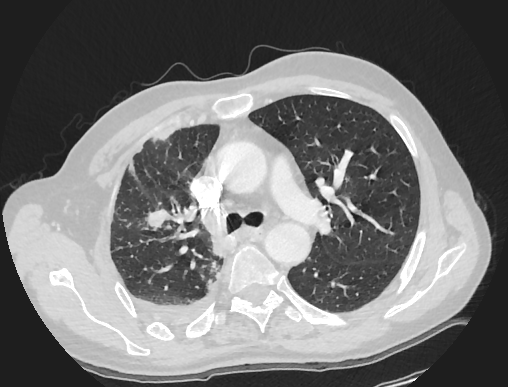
Chest CT with intravenous contrast, six axial slices from top to bottom, lung window.
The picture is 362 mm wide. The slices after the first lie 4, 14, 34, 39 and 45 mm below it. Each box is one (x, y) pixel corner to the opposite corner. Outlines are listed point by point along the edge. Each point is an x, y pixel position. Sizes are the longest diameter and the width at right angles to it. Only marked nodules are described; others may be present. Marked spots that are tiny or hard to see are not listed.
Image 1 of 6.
This slice shows two pulmonary nodules. (1) 18 x 13 mm solid nodule in the right upper lobe, outline 170,215 167,213 168,212 165,209 162,208 149,213 146,220 150,226 159,227 166,219 170,217. (2) 10 x 5 mm solid nodule in the right mid zone, posterior, within (207, 278) to (213, 290).
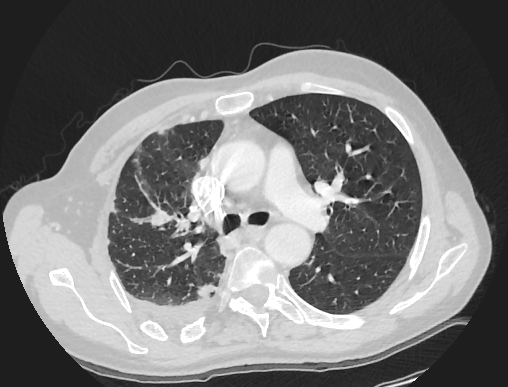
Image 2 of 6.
This slice shows two pulmonary nodules. (1) 15 x 12 mm solid nodule in the right upper lobe, outline 151,223 153,225 160,226 172,220 164,211 158,210 152,216. (2) Solid nodule, 14 x 11 mm, in the right mid lung, posterior, outline 198,287 197,294 201,298 208,298 210,293 214,291 215,288 212,284 204,284.
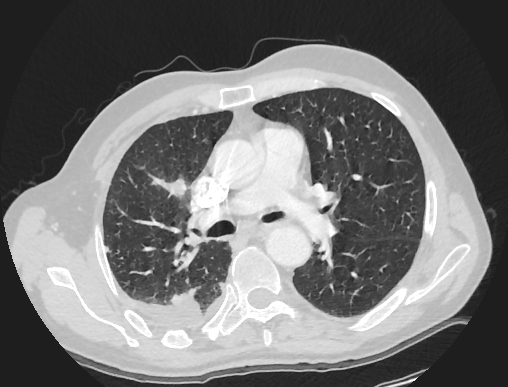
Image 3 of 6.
This slice shows a solid nodule of about 26 x 22 mm in the right mid zone, posterior. Outline: 195,288 191,289 187,293 186,292 179,295 175,294 171,299 172,305 180,315 190,318 203,315 199,303 194,298 196,291.
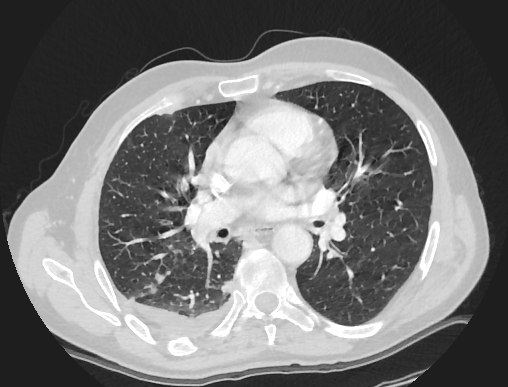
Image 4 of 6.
This slice shows at least two nodules. (1) Cluster of touching nodules or irregular nodule, 13 x 8 mm, in the right mid zone, posteriorly, outline 171,271 168,271 166,273 167,275 166,276 162,276 156,273 155,278 159,284 163,281 165,277 170,274. (2) 11 x 8 mm solid lesion in the right lower lobe, posterior, within (221, 280) to (231, 293).
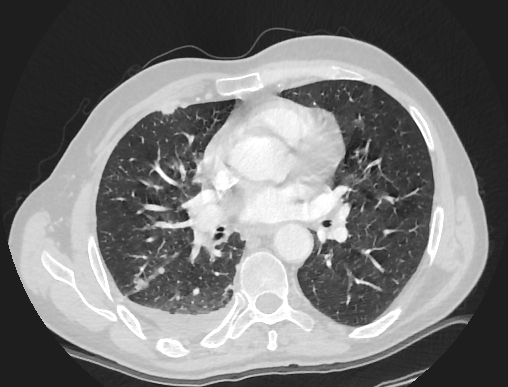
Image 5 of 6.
This slice shows a rounded nodule of about 10 x 10 mm in the right lung, posterior, close to the pleura. Distance to the pleura is about 8 mm. It lies within (136, 278) to (148, 291).
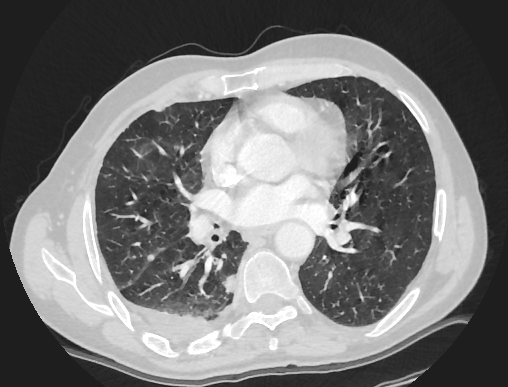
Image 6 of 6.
Two nodules are seen on this slice. (1) Nodule, 7 mm, in the right lung, posteriorly, within (147, 254) to (155, 261). (2) 16 x 11 mm solid lesion in the right lower lobe, posteriorly, outline 236,274 227,277 222,282 222,284 225,287 225,292 228,295 230,293 233,294 236,284.
Conclusion: These slices show multiple nodules in the right lung.